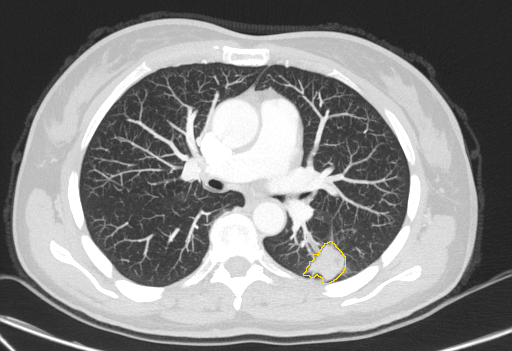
CT of the chest, 10 mm axial MIP, lung window (level -450, width 1500 HU).
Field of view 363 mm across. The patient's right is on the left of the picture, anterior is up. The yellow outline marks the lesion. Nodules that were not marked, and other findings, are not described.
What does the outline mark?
A solid mass is seen in the left mid lung, posterior; it measures about 31 by 26 mm on this projection.